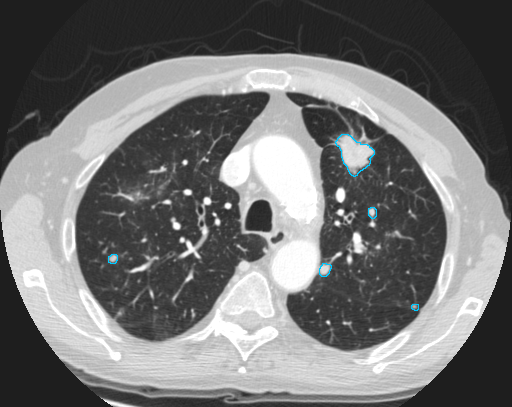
Chest CT, transverse slice, lung window settings.
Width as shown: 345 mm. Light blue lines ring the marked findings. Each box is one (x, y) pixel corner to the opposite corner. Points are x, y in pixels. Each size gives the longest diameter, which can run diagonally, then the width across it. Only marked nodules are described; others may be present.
- Findings: There are five pulmonary nodules on this slice. (1) 6 mm nodule in the right upper lung, away from the chest wall, within (109, 255) to (116, 262). (2) 9 by 6 mm solid nodule in the left upper zone, abutting the mediastinal or hilar structures, within (320, 264) to (330, 275). (3) Solid nodule, 28 by 22 mm, in the left upper lung, anterior, within (336, 135) to (373, 175). (4) 7 by 5 mm nodule in the upper zone of the left lung, away from the chest wall, within (369, 208) to (375, 217). (5) Nodule, 4 mm, in the left upper lung, posteriorly, at (415, 307).
- Impression: Five pulmonary nodules in both lungs, the largest 28 mm on this slice.